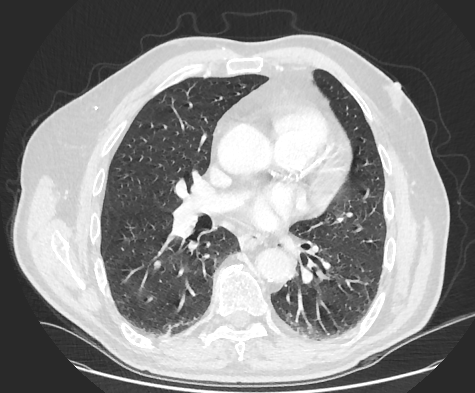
CT of the lungs, transverse slice, lung window settings.
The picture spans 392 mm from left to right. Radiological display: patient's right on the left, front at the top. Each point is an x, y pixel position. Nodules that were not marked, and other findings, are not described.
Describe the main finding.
Solid nodule in the right lung, posterior, about 5 mm. It is larger on the slices above.
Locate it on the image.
It lies at (157, 264).